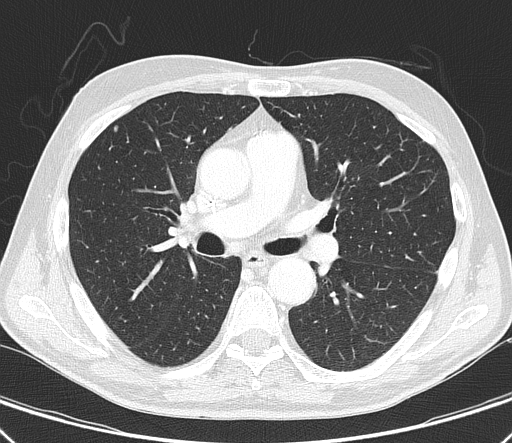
Thoracic CT with intravenous contrast, an overview slice, then enlarged views.
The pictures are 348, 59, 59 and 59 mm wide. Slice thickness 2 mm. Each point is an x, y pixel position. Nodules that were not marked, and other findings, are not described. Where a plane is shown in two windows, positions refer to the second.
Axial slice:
There is a nodule in the right mid lung, anterior, subpleural, measuring about 6 by 4 mm. Location on the image: (116, 129).
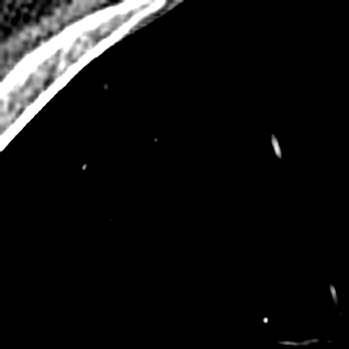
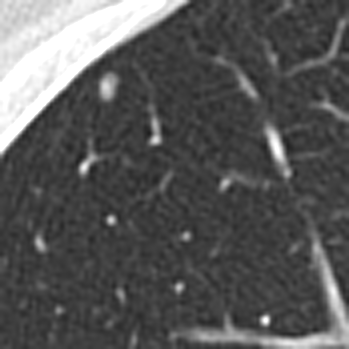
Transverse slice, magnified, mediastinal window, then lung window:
A nodule is seen in the lung, subpleural; it measures about 6 by 4 mm on this slice. Location on the image: (110, 87).
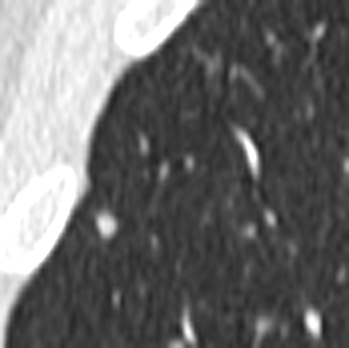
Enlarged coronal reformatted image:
A nodule is seen in the lung; it measures about 5 mm on this plane. Position: (109, 225).
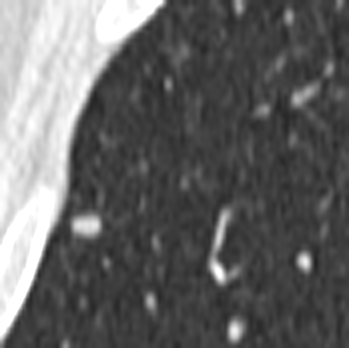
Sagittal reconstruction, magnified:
There is a nodule in the lung, measuring about 6 mm. Location on the image: (89, 226).
Impression: Nodule in the right mid lung. It has a volume of about 70 mm³ and a craniocaudal extent of 5 mm.